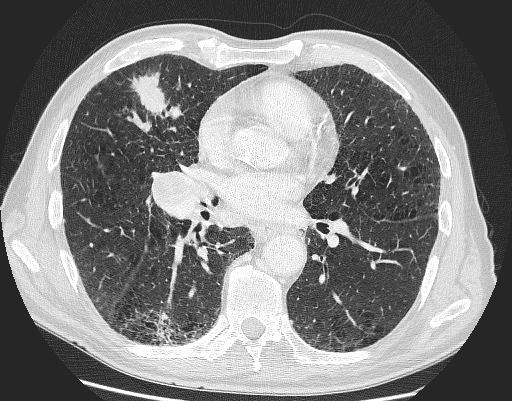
Chest CT, series of five axial images, cranial to caudal, lung window (level -500, width 1500 HU).
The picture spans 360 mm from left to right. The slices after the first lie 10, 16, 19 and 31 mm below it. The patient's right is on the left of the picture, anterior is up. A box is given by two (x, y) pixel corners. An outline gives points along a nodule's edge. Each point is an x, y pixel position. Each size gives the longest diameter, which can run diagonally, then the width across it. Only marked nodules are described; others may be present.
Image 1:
There are two pulmonary lesions on this slice. (1) 3.2 x 2.5 cm solid mass in the right lung, anterior, peripheral, within (131, 72)-(166, 114). (2) Solid nodule, 1.0 x 0.7 cm, in the right mid zone, posterior, outline (162, 312) (161, 320) (159, 322) (159, 324) (161, 325) (160, 326) (164, 325) (161, 320) (162, 319) (165, 320) (169, 317).
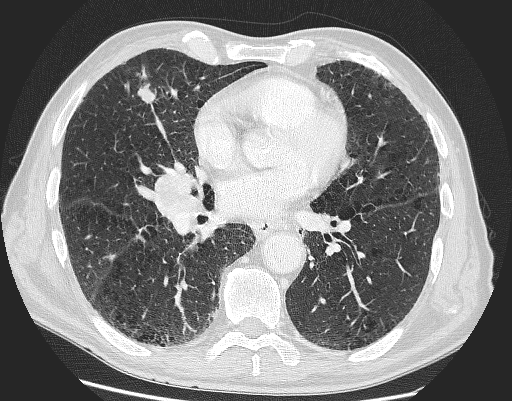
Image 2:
This slice shows a solid mass of about 1.5 x 1.3 cm in the right lung, anterior. It is larger on the slices above. Location on the image: (137, 83)-(156, 103).
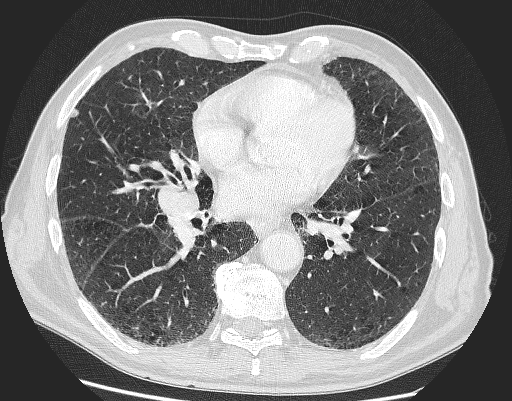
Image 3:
This slice shows an oval solid nodule of about 0.8 x 0.5 cm in the right lung, anterior, abutting the pleura. Its bounding box is (71, 108)-(79, 118).
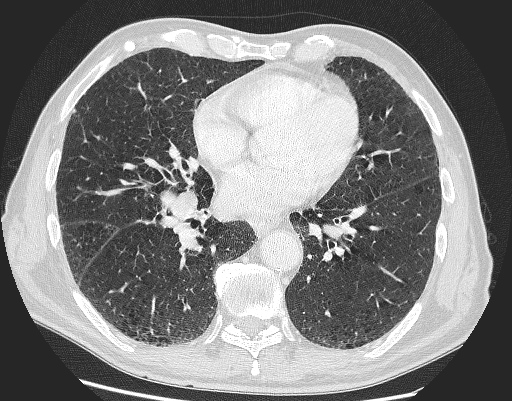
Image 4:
This slice shows a solid nodule of about 0.5 x 0.3 cm in the right lung, anteriorly. Location on the image: (71, 109)-(77, 114).
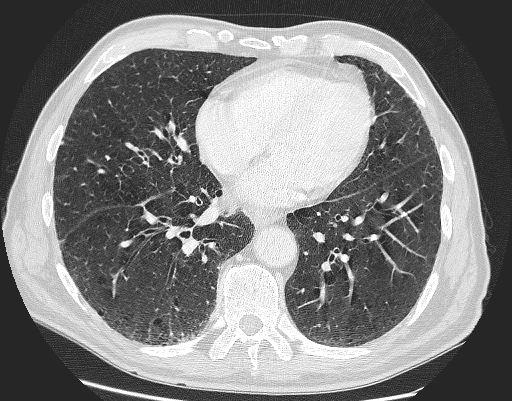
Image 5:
No nodule is recorded at this level.
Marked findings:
These slices show three lesions in the right lung.